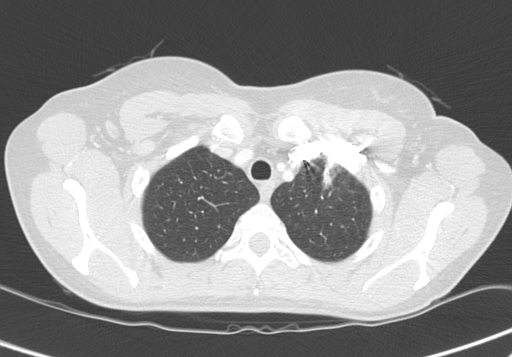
Chest CT with intravenous contrast, axial slice, lung window settings.
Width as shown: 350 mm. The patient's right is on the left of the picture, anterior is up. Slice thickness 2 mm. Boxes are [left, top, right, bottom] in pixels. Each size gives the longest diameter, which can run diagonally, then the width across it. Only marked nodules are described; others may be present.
Description: Pulmonary nodule in the upper zone of the left lung, anteriorly, about 1.7 x 0.9 cm. Position: [323, 166, 334, 190].